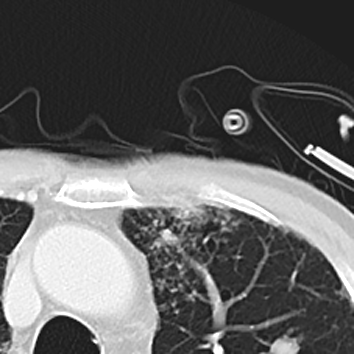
CT of the chest, four magnified axial slices from top to bottom, lung window settings.
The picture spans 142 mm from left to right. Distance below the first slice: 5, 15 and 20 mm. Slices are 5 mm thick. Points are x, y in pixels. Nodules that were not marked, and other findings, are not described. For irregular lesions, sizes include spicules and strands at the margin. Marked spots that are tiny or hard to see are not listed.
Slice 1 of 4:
This slice shows at least two nodules. (1) 1.1 x 0.8 cm lesion, at (166, 238). (2) Irregular nodule or cluster of touching nodules, 2.8 x 0.9 cm, at (187, 217).
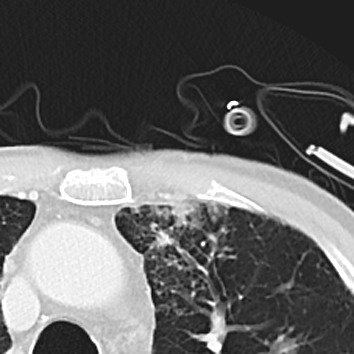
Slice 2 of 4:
This slice shows at least two lesions. (1) 1.0 x 0.7 cm lesion, at (165, 236). (2) 4.1 x 1.1 cm elongated opacity, at (185, 214).
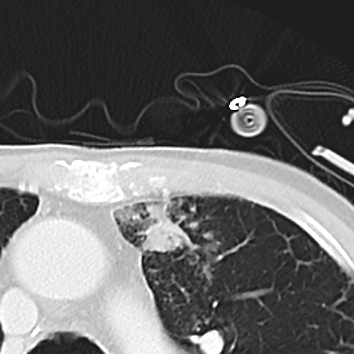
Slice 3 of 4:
This slice shows an irregular nodule or cluster of touching nodules of about 2.9 x 2.3 cm in the lung.
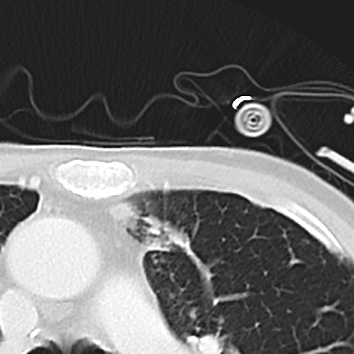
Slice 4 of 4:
There is a group of merging nodules or irregular mass in the lung, measuring about 3.4 x 1.3 cm.
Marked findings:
Multiple pulmonary lesions.